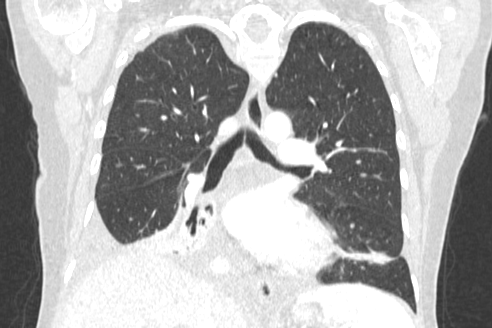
Thoracic CT, contrast-enhanced, coronal reformat, lung window.
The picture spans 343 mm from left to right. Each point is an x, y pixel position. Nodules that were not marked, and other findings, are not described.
There is a nodule in the left lower lobe, measuring about 4 mm. Location on the image: (352, 225).